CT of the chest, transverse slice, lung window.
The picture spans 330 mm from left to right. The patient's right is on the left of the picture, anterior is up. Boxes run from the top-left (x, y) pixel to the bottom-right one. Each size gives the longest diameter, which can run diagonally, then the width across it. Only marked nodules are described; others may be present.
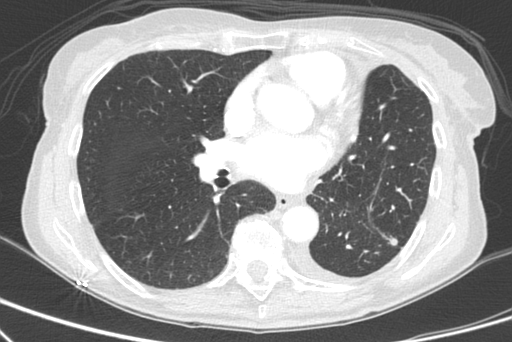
Description: A solid nodule is seen in the left lung, posteriorly; it measures about 7 mm on this slice. It lies within (389, 237) to (397, 246).